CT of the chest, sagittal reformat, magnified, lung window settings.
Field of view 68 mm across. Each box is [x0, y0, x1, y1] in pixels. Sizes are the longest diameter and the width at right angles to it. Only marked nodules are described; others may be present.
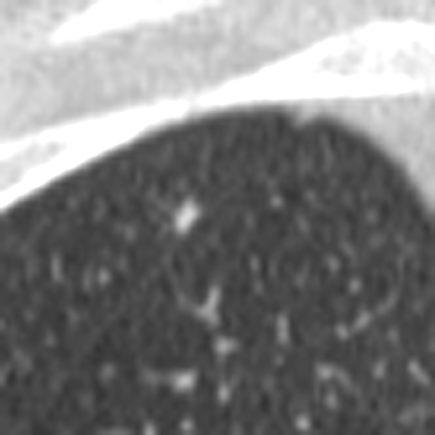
FINDINGS: Nodule in the lung, about 4 mm. Location on the image: [180, 205, 200, 229].